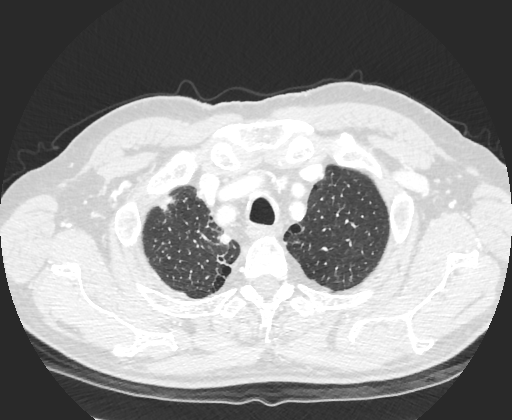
Thoracic CT with intravenous contrast, five axial slices from top to bottom, lung window (level -550, width 1400 HU).
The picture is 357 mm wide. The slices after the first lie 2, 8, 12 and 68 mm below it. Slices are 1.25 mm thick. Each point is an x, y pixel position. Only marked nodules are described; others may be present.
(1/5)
A solid nodule is seen in the right apical zone, anterior; it measures about 1.3 x 0.8 cm on this slice. It lies at (164, 202).
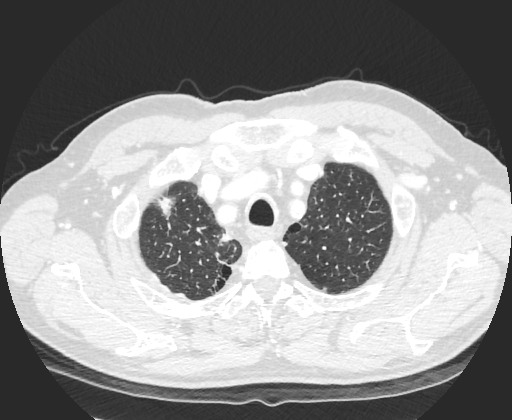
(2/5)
Solid nodule in the apical zone of the right lung, anterior, about 1.1 x 0.8 cm. It lies at (164, 204).
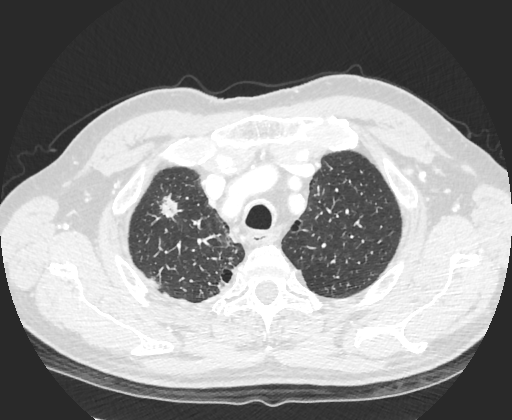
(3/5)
Lobulated or irregular solid nodule in the apical zone of the right lung, anterior, about 1.5 x 1.3 cm. It is of uniform soft-tissue density and hides the vessels within it. Location on the image: (169, 210).
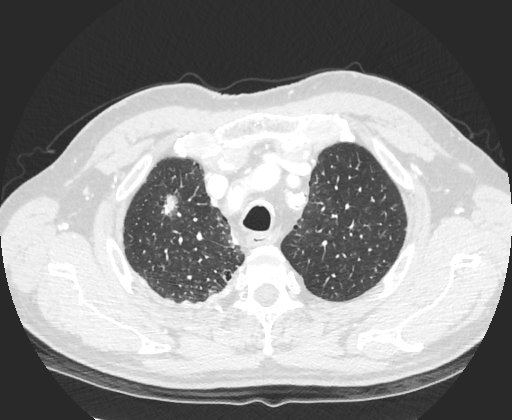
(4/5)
A solid nodule is seen in the right apical zone, anterior; it measures about 1.3 x 0.7 cm on this slice. Location on the image: (171, 203).
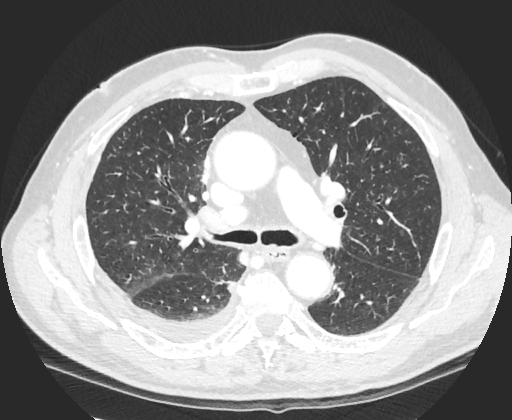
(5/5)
No nodule is recorded at this level.
Summary: Solid nodule in the right apical lung, up to 1.5 cm on these images.